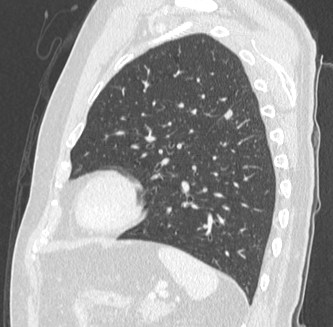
CT of the chest with intravenous contrast, sagittal reformatted image, lung window settings.
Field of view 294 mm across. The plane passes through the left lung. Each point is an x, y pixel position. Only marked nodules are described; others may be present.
- Findings: Solid pulmonary nodule in the left lung, posteriorly, about 0.9 x 0.5 cm.
- Appearance: It is dense throughout, with no ground-glass part.
- Position: It lies at (230, 112).